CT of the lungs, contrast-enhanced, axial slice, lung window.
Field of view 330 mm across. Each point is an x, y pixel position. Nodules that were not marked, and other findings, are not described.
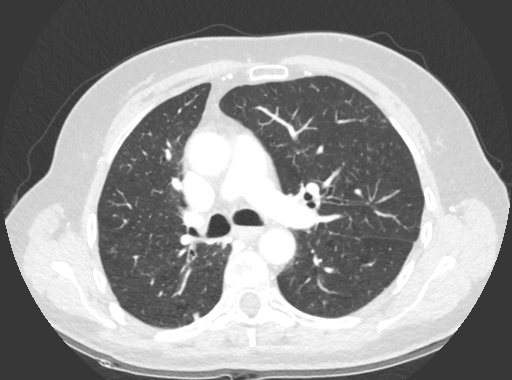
On this image: Nodule in the right lung, posterior, about 6 by 4 mm. Location on the image: (196, 315).
IMPRESSION: 6 mm nodule in the right lung.